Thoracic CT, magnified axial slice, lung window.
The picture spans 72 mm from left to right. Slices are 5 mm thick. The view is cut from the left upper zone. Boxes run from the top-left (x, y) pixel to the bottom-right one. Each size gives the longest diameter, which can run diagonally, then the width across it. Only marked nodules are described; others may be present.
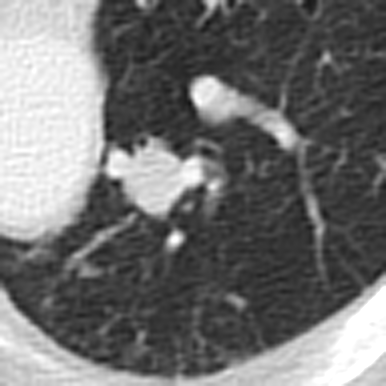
There is a solid pulmonary nodule in the upper zone of the left lung, measuring about 13 by 10 mm. It lies within (129, 145) to (184, 212).